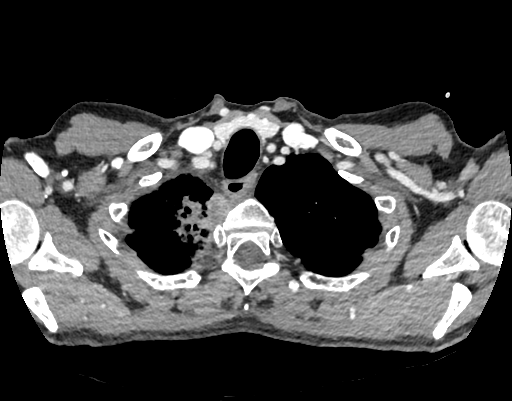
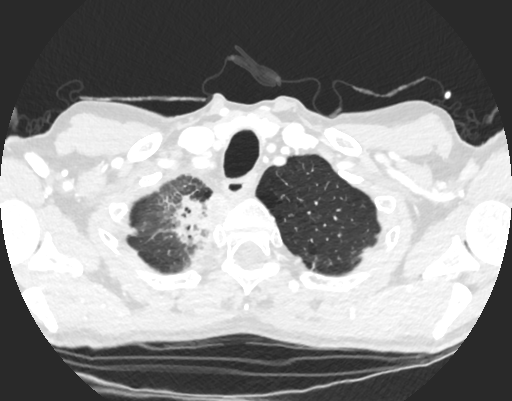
CT of the lungs with intravenous contrast, transverse slice, shown in a soft-tissue window and a lung window.
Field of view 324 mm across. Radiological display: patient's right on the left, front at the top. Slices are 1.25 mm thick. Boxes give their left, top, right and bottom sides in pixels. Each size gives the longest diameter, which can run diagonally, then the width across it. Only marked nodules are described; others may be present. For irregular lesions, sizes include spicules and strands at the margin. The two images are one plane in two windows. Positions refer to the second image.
- Findings: There is a mass in the right upper lobe, measuring about 5.2 x 3.6 cm.
- Position: It lies within left=174, top=192, right=228, bottom=272.
- Impression: Mass in the right upper lobe, 5.2 cm.